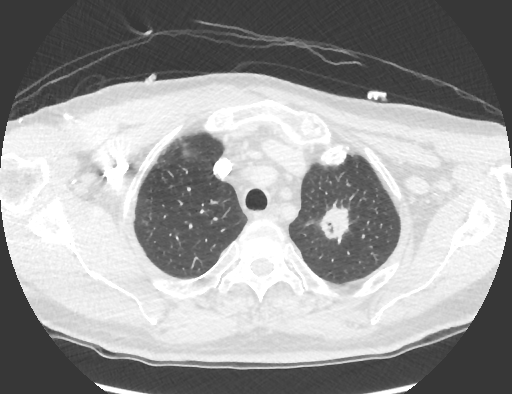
CT of the chest, contrast-enhanced, axial slice, lung window (level -600, width 1500 HU).
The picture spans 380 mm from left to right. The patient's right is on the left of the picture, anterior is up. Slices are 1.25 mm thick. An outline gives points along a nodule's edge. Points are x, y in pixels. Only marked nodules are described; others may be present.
A solid mass is seen in the left upper lobe, surrounded by aerated lung; it measures about 2.7 x 2.2 cm on this slice. Outline: 334,204 330,210 324,215 321,222 321,229 327,238 340,239 349,230 349,214 343,206 338,208.